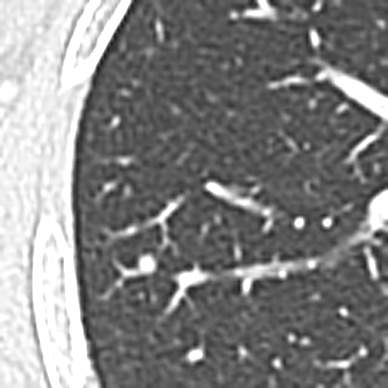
Chest CT, axial image, magnified, lung window (level -600, width 1500 HU).
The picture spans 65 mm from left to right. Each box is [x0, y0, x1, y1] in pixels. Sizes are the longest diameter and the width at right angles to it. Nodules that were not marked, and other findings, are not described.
- Findings: There is a nodule in the lung, measuring about 4 mm.
- Position: It lies within [140, 255, 159, 278].
- Impression: Nodule in the lung, mean diameter 4 mm.